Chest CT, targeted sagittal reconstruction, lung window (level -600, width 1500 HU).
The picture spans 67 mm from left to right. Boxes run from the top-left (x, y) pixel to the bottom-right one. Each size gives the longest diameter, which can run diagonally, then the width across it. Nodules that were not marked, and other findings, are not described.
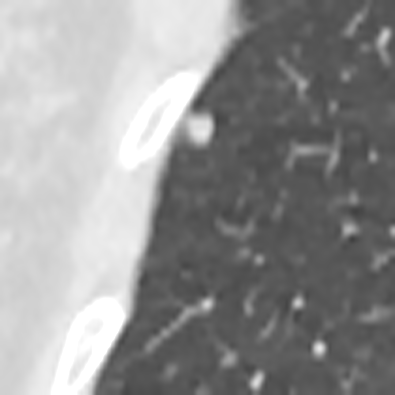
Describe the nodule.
Nodule in the lung, about 6 mm.
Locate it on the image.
Location on the image: (185, 117) to (215, 145).